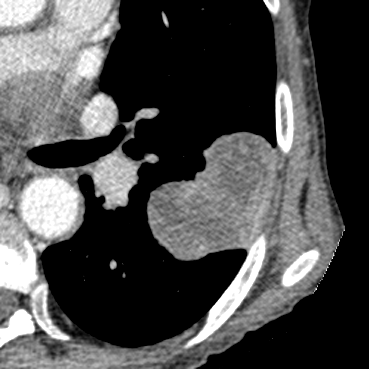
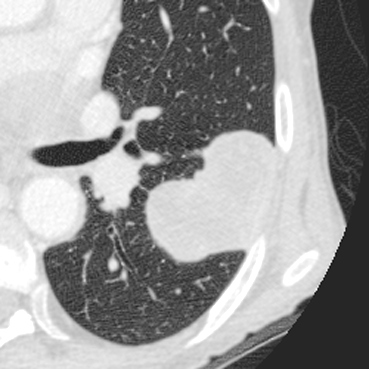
Chest CT, several views of one mass.
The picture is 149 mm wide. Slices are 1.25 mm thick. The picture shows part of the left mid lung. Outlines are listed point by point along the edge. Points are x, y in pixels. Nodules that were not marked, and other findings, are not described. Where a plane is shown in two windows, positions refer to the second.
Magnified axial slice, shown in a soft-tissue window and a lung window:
There is a solid mass in the mid zone of the left lung, abutting the pleura, measuring about 6.3 x 4.4 cm. On the soft-tissue window it remains visible, about 40 HU. Its edge follows 268,139 250,131 219,134 204,150 201,171 191,179 158,185 149,195 146,213 155,245 182,262 246,251 262,229 276,181 276,149.
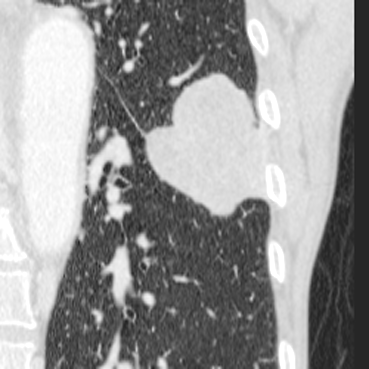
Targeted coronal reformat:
There is a solid mass in the mid zone of the left lung, measuring about 5.9 x 5.0 cm. Its edge follows 212,72 183,87 173,106 173,124 151,129 146,144 161,180 200,202 210,214 230,217 244,200 265,196 271,143 257,123 245,89 224,72.
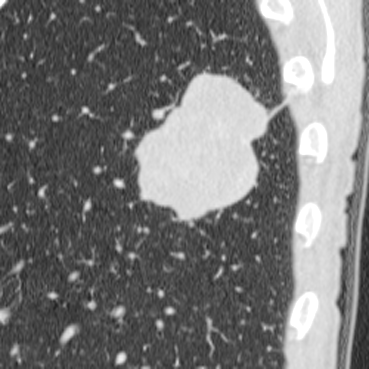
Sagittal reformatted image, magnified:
A solid mass is seen in the left mid lung; it measures about 6.2 x 5.0 cm on this plane. Its edge follows 233,77 196,74 168,118 147,131 135,149 144,199 168,207 179,219 234,205 257,184 252,139 266,133 267,109.
Conclusion: Solid mass in the mid zone of the left lung. It measures 6.3 x 4.4 cm on its widest slice and 60 mm from top to bottom, volume about 70 mL.